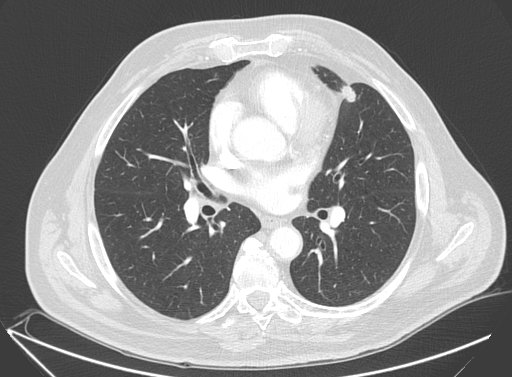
Chest CT with intravenous contrast, transverse slice, lung window (level -600, width 1600 HU).
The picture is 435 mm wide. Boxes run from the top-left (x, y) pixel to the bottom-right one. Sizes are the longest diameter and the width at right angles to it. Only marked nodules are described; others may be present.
- Findings: There is a solid nodule in the left mid zone, anterior, measuring about 14 x 10 mm.
- Position: (341, 86) to (354, 101).